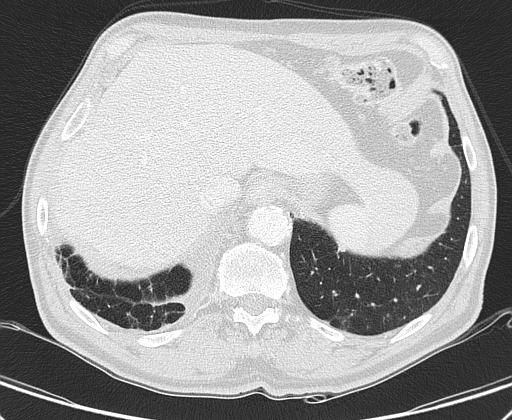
CT of the chest, axial slice, lung window (level -500, width 1500 HU).
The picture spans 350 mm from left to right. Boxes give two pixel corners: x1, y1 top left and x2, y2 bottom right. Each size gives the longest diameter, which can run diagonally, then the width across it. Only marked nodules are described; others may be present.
{"findings": "This slice shows a solid lung nodule of about 7 mm in the left basal zone.", "position": "x1=336 y1=245 x2=346 y2=254."}